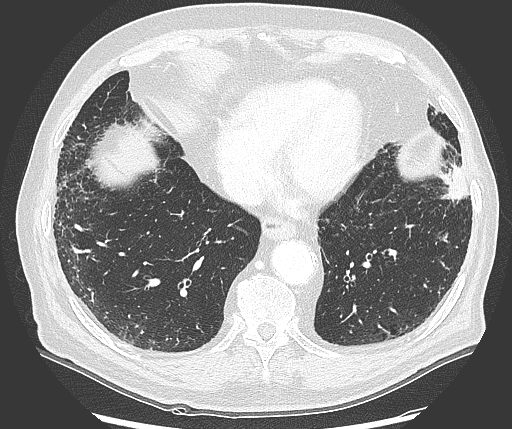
CT of the lungs, axial image, lung window settings.
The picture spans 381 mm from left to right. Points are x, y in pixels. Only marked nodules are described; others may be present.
This slice shows a solid nodule of about 28 by 21 mm in the left lower lung. Position: (458, 188).